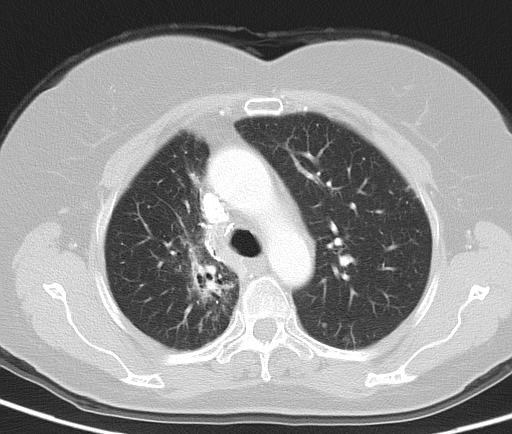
CT of the lungs with intravenous contrast, transverse slice at the level of the upper lung zones, lung window settings.
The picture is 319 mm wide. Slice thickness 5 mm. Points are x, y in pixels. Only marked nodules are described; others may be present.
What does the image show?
Nodule in the upper zone of the left lung, posteriorly, peripheral, about 4 mm.
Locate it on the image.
Position: (325, 325).